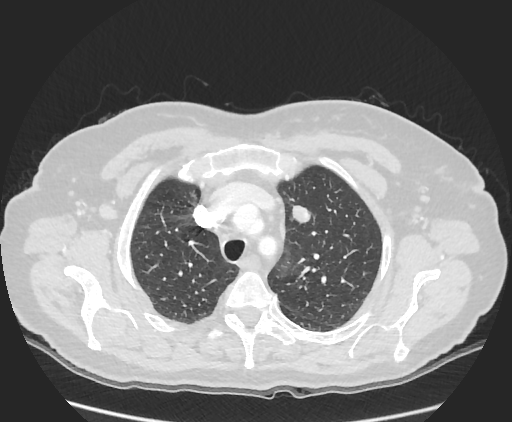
Chest CT, series of six axial images, cranial to caudal, lung window (level -500, width 1500 HU).
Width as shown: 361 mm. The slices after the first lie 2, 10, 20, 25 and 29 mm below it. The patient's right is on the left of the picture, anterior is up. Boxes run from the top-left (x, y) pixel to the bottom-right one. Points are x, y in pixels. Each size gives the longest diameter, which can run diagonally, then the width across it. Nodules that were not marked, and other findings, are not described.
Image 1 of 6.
A solid nodule is seen in the left upper lobe; it measures about 15 x 11 mm on this slice. It is of uniform soft-tissue density and hides the vessels within it. It lies within (293, 205) to (311, 224).
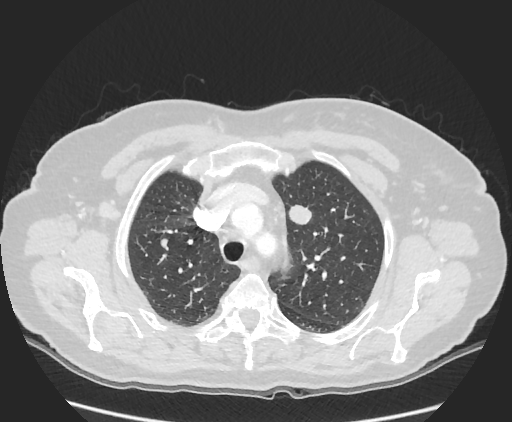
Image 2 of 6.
There are two pulmonary nodules on this slice. (1) 6 x 4 mm nodule in the right upper lung, at (164, 242). (2) Solid nodule, 16 x 13 mm, in the left upper lobe, within (290, 205) to (311, 223).
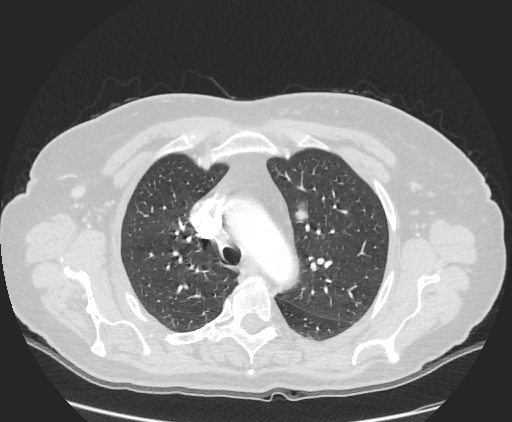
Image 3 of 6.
There is a solid nodule in the left upper lobe, measuring about 9 mm. This slice passes near its lower edge. Position: (296, 210) to (308, 220).
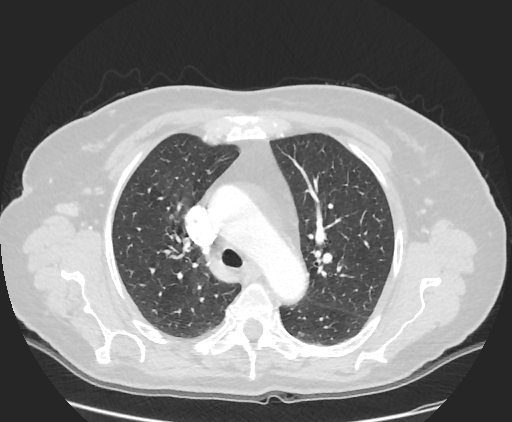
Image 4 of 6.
A nodule is seen in the upper zone of the right lung; it measures about 4 mm on this slice. This slice passes near its upper edge. Location on the image: (171, 217).
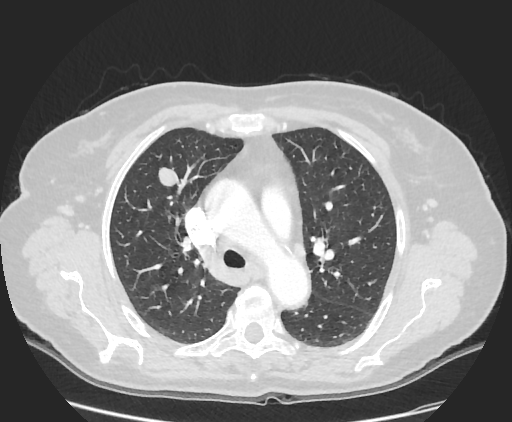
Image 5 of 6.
There are two pulmonary nodules on this slice. (1) 16 x 12 mm nodule in the right upper lung, anterior, away from the chest wall, within (159, 166) to (177, 187). (2) Nodule, 3 mm, in the upper zone of the right lung, at (169, 217).
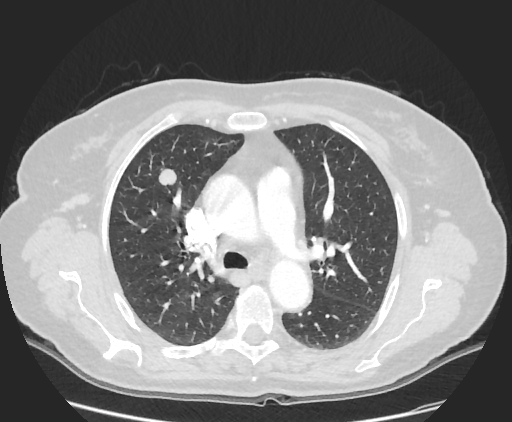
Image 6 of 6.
There are two pulmonary nodules on this slice. (1) 13 x 12 mm nodule in the right upper lung, anterior, surrounded by aerated lung, within (160, 169) to (176, 185). (2) Nodule, 6 mm, in the upper zone of the right lung, within (208, 275) to (214, 282).
Impression: Multiple pulmonary nodules in both lungs.